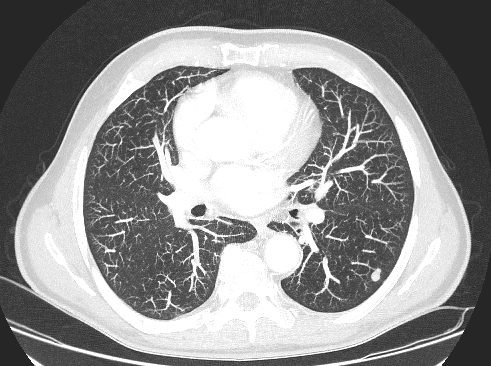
Thoracic CT with intravenous contrast, axial MIP over 10 mm, lung window settings.
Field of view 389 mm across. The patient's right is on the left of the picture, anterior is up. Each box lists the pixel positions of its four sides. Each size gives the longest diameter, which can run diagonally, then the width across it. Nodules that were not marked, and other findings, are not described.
Description: There is a solid nodule in the left mid zone, posteriorly, measuring about 12 by 9 mm. Position: left=370, top=269, right=381, bottom=282.
IMPRESSION: Left mid zone: solid nodule, 12 mm.